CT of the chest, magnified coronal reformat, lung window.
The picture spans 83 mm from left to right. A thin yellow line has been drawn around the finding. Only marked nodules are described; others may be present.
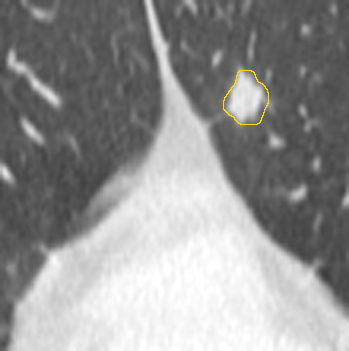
{"findings": "This plane shows a solid nodule of about 13 by 10 mm in the lung.", "appearance": "It is dense throughout, with no ground-glass part."}